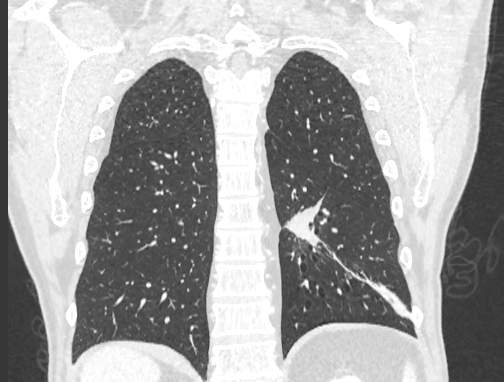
CT of the lungs with intravenous contrast, coronal reformatted image, lung window.
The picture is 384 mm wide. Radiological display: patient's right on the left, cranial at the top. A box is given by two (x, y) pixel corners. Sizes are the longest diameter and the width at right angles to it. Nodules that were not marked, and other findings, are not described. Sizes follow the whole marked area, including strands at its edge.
FINDINGS: A solid mass is seen in the left lower lobe; it measures about 35 x 23 mm on this plane. Position: (290, 200)-(320, 245).